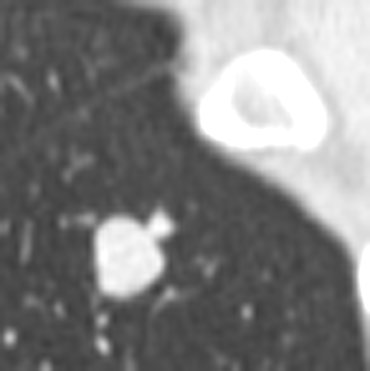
Chest CT, sagittal reformat, magnified, lung window.
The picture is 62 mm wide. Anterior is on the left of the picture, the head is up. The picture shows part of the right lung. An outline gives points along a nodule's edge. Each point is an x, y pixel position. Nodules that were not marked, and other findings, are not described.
- Findings: A rounded solid nodule is seen in the right lung; it measures about 1.5 x 1.4 cm on this plane.
- Appearance: It is of uniform soft-tissue density and hides the vessels within it.
- Position: Its outline runs through (109, 216) (93, 241) (101, 290) (115, 298) (155, 291) (168, 270) (164, 237) (148, 233) (128, 216).
- Impression: 1.5 cm solid nodule in the right lung.